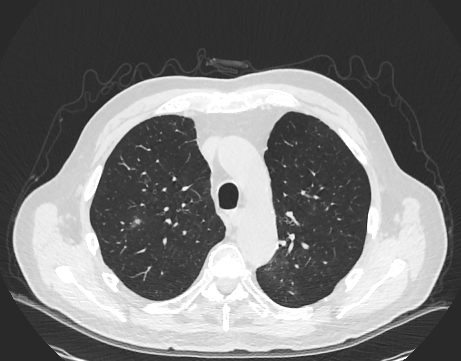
Thoracic CT, non-contrast, axial slice, lung window.
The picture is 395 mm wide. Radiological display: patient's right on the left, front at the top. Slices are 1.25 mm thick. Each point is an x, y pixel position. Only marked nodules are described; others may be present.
{"findings": "There is a solid nodule in the upper zone of the right lung, measuring about 0.5 x 0.5 cm.", "position": "It lies at (138, 221)."}